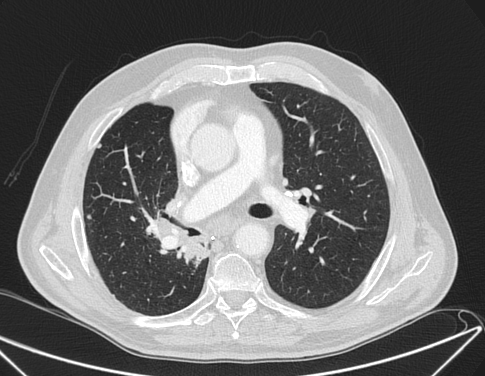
Thoracic CT with intravenous contrast, axial slice, lung window.
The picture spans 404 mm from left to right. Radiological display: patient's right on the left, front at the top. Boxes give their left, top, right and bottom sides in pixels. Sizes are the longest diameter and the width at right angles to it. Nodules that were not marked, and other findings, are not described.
Findings: Solid lung nodule in the right mid lung, abutting the mediastinal or hilar structures, about 23 x 20 mm. It is of uniform soft-tissue density and hides the vessels within it. It lies within left=185, top=238, right=210, bottom=260.